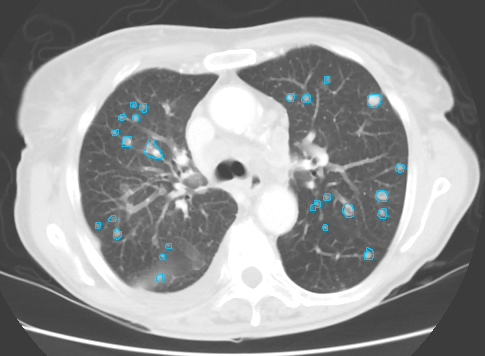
Chest CT, axial slice, lung window settings.
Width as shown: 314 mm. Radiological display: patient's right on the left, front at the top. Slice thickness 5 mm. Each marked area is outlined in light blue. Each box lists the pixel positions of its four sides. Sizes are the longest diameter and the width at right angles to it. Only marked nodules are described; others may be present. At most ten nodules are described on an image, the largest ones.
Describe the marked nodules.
This slice shows many nodules. (1) Nodule, 6 x 4 mm, in the right lung, posteriorly, subpleural, within left=114, top=229, right=120, bottom=238. (2) Nodule, 6 mm, in the right lung, surrounded by aerated lung, within left=123, top=137, right=130, bottom=145. (3) Nodule, 14 x 9 mm, in the right lung, within left=144, top=140, right=161, bottom=157. (4) 7 x 4 mm irregular nodule or cluster of touching nodules in the left upper lung, away from the chest wall, within left=311, top=201, right=319, bottom=209. (5) Nodule, 9 x 6 mm, in the left lung, away from the chest wall, within left=343, top=204, right=352, bottom=216. (6) Nodule, 7 mm, in the left lung, posterior, close to the pleura, within left=365, top=248, right=372, bottom=258. (7) 9 mm nodule in the left lung, anteriorly, close to the pleura, within left=368, top=95, right=380, bottom=106. (8) 8 mm nodule in the left lung, within left=376, top=191, right=386, bottom=200. (9) 6 mm nodule in the left lung, within left=378, top=209, right=385, bottom=217. (10) 5 mm nodule in the left lung, peripheral, within left=396, top=164, right=403, bottom=171.